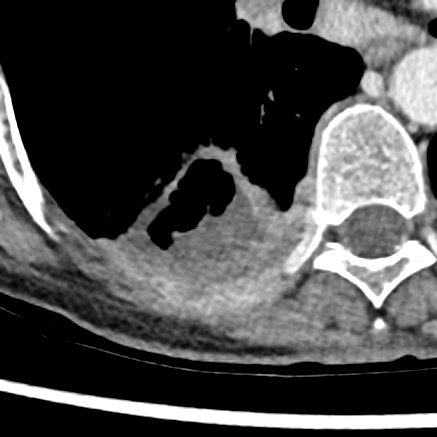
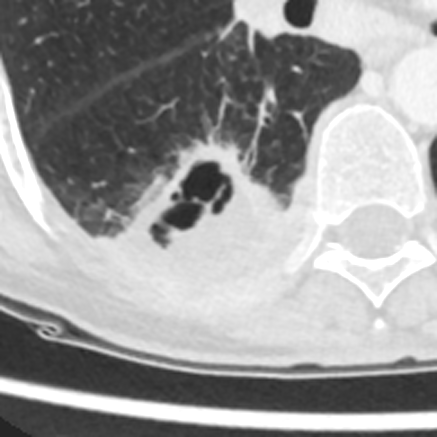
Chest CT, multiplanar views of a mass.
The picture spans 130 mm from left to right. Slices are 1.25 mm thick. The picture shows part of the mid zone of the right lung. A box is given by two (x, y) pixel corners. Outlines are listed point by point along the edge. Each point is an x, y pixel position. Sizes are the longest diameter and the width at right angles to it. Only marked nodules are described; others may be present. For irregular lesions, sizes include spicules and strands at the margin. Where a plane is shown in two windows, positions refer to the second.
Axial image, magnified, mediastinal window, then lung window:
A cavitating mass is seen in the right mid lung; it measures about 64 x 44 mm on this slice. There is cavitation within it. Its edge follows (303, 179) (284, 198) (255, 180) (237, 144) (213, 129) (179, 151) (169, 174) (97, 242) (158, 285) (218, 281) (262, 267) (291, 245).
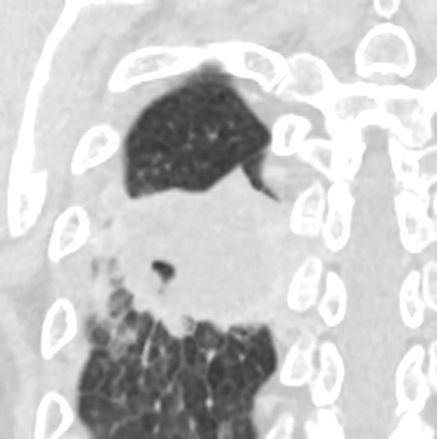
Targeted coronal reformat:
Irregular mass in the right mid lung, about 72 x 60 mm. Its bounding box is (81, 165)-(294, 347).
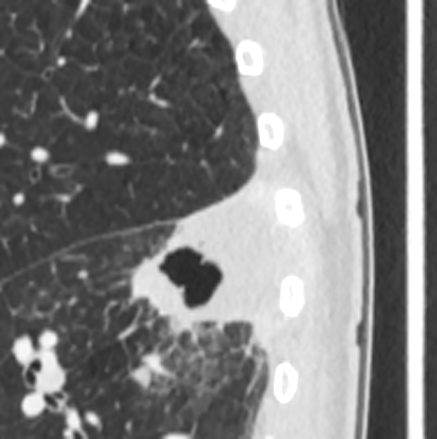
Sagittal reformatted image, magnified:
An irregular cavitating mass is seen in the right mid lung; it measures about 55 x 49 mm on this plane. Outline: (252, 177) (227, 198) (175, 218) (160, 247) (130, 268) (129, 296) (153, 307) (168, 334) (240, 327) (257, 348) (255, 360) (264, 361) (267, 337) (280, 329) (273, 293) (288, 239).
IMPRESSION: Cavitating mass in the right mid zone. It has a volume of about 56 mL and a craniocaudal extent of 60 mm.